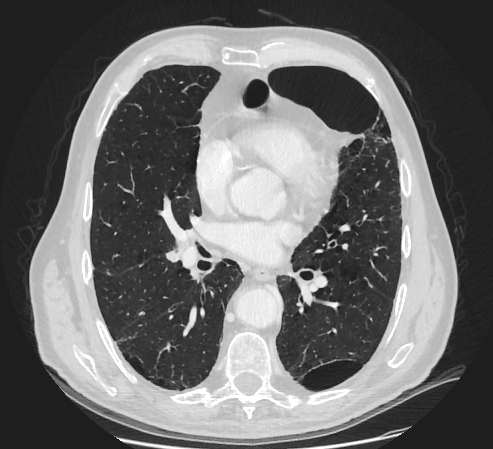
CT of the chest, transverse slice, lung window settings.
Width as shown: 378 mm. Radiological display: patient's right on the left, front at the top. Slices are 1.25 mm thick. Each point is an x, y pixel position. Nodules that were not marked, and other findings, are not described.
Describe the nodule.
Solid lesion in the right mid zone, abutting the mediastinal or hilar structures, about 11 by 8 mm.
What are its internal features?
It is of uniform soft-tissue density and hides the vessels within it.
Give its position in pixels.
Location on the image: (172, 256).